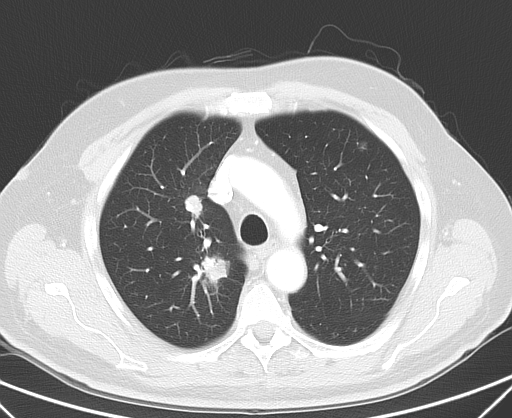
CT of the lungs with intravenous contrast, axial slice, lung window settings.
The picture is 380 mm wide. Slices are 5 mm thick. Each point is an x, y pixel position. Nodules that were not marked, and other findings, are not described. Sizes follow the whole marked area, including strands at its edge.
On this image: This slice shows two pulmonary nodules. (1) 17 x 10 mm solid nodule in the right upper zone, at (197, 206). (2) 20 x 19 mm solid nodule in the right upper zone, surrounded by aerated lung, at (213, 273).
Conclusion: Two pulmonary nodules in the right lung, the largest 20 mm on this slice.